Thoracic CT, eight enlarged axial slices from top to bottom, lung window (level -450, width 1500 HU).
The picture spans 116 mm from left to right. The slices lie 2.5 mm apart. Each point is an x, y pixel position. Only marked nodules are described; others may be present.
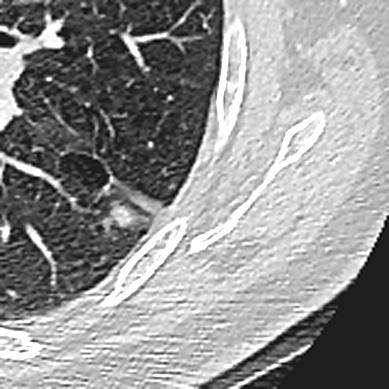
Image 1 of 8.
A solid nodule is seen in the lung; it measures about 11 x 9 mm on this slice. This slice passes near its upper edge.
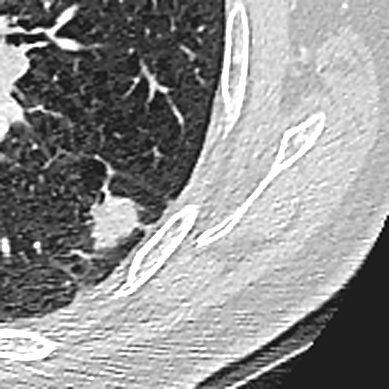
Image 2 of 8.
Solid nodule in the lung, about 19 x 15 mm.
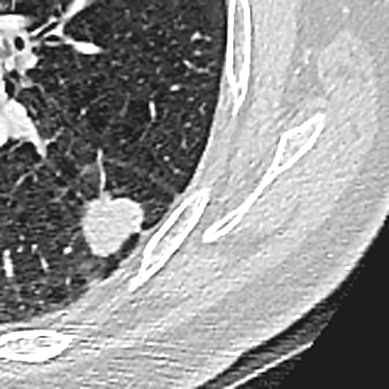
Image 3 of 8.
There is a solid nodule in the lung, abutting the pleura, measuring about 21 x 18 mm. It is dense throughout, with no ground-glass part.
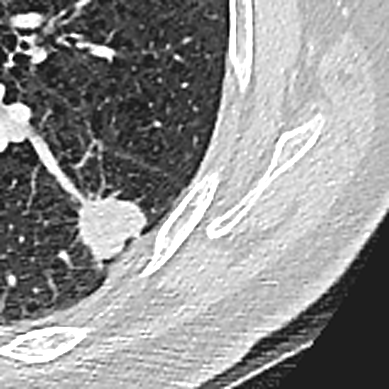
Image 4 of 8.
This slice shows a solid nodule of about 22 x 21 mm in the lung, against the costal pleura.
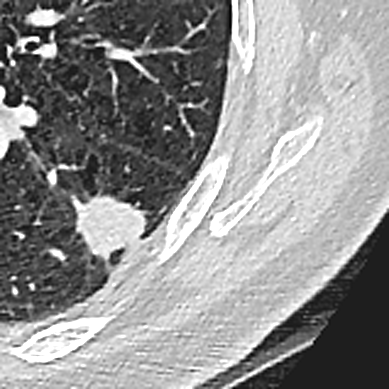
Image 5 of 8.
A solid nodule is seen in the lung, against the costal pleura; it measures about 24 x 19 mm on this slice.
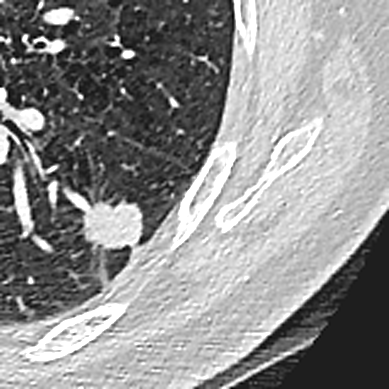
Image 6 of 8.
There is a solid nodule in the lung, against the costal pleura, measuring about 20 x 18 mm.
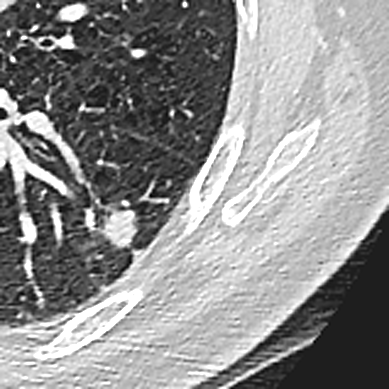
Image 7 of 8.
Solid nodule in the lung, about 12 x 11 mm. This slice passes near its lower edge.
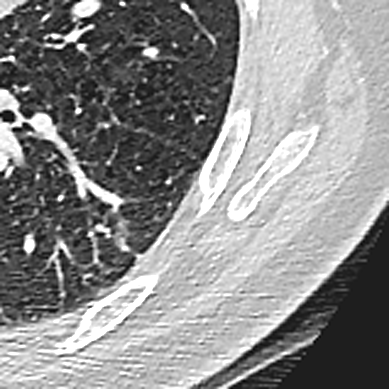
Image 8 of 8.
A solid nodule is seen in the lung; it measures about 10 x 5 mm on this slice. It is larger on the slices above. It lies at (122, 235).
Summary: Solid nodule in the lung. It has a volume of about 3.7 mL and a craniocaudal extent of 19 mm.